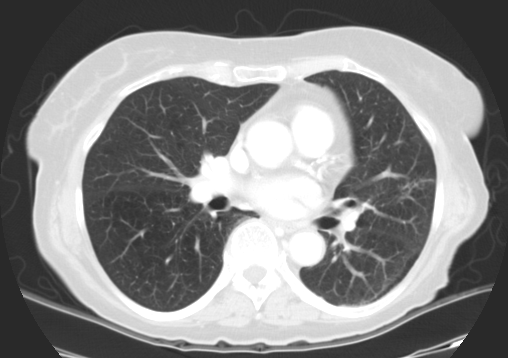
Thoracic CT, series of four axial images, cranial to caudal, lung window (level -550, width 1400 HU).
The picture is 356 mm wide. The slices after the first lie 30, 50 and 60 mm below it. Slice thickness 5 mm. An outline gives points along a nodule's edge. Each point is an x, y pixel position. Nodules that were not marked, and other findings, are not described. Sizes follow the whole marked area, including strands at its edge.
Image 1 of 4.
No nodule is recorded at this level.
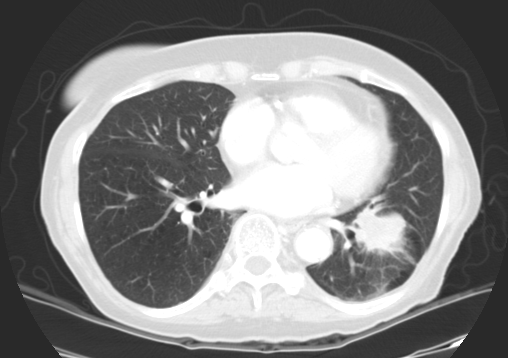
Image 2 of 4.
This slice shows a solid mass of about 40 x 31 mm in the left lower zone. Its outline runs through 349,226 368,250 375,247 391,252 400,250 392,246 400,238 404,225 398,216 379,218 373,214 379,208 367,207 353,222 360,228.
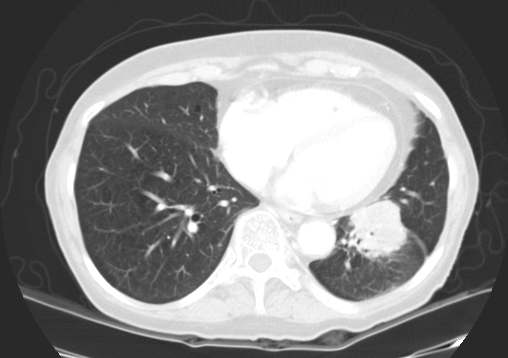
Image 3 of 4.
A solid mass is seen in the lower zone of the left lung; it measures about 42 x 41 mm on this slice. It is of uniform soft-tissue density and hides the vessels within it. Its edge follows 389,201 354,211 356,238 362,240 359,251 369,249 366,254 376,256 399,248 405,230 399,221 399,209.
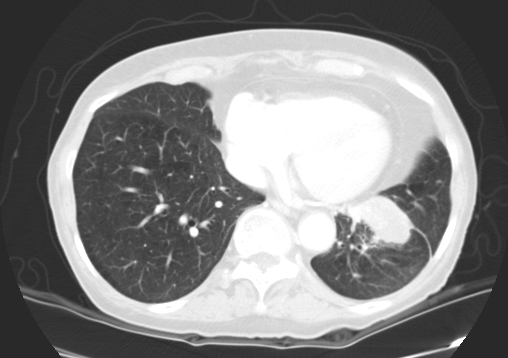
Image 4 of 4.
Solid mass in the lower zone of the left lung, about 46 x 32 mm. Its outline runs through 350,210 352,231 363,220 375,231 375,242 382,239 403,243 412,227 401,210 382,197 372,197.
IMPRESSION: Solid mass in the lower zone of the left lung, up to 46 mm on these images.